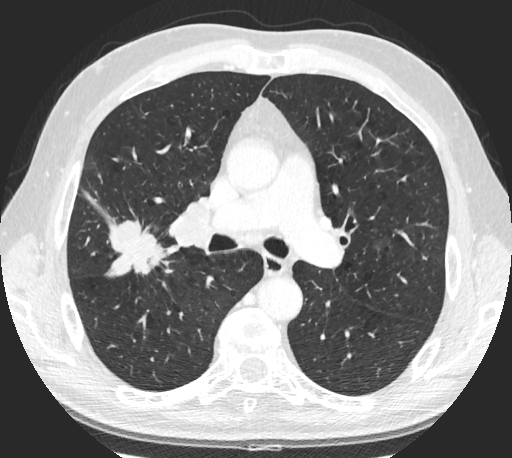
CT of the chest, contrast-enhanced, axial image, lung window (level -550, width 1400 HU).
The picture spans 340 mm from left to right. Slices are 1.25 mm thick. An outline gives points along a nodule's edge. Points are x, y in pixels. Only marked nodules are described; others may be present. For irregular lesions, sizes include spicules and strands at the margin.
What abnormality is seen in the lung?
Irregular solid mass in the right mid zone, about 3.9 x 3.6 cm.
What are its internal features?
It is of uniform soft-tissue density and hides the vessels within it.
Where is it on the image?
Outline: (112, 226) (114, 248) (123, 252) (113, 264) (115, 273) (133, 262) (136, 271) (147, 272) (146, 258) (153, 255) (151, 263) (162, 255) (152, 236) (140, 236) (137, 223).